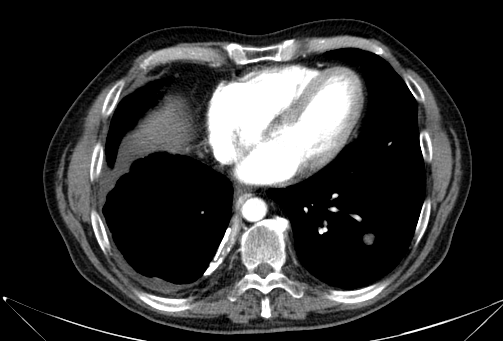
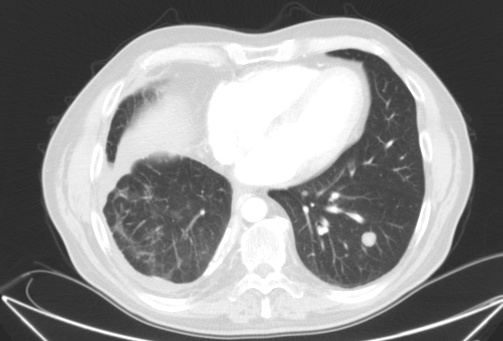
Thoracic CT, axial image at the level of the lower lung zones, mediastinal window, then lung window.
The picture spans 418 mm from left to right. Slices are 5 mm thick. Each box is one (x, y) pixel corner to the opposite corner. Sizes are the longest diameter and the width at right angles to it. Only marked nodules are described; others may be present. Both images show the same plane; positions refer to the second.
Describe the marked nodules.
Two nodules are seen on this slice. (1) Pulmonary nodule, 6 mm, in the left lower zone, within (302, 190) to (308, 196). (2) 15 by 12 mm pulmonary nodule in the left lower lobe, posterior, away from the chest wall, within (362, 231) to (376, 246).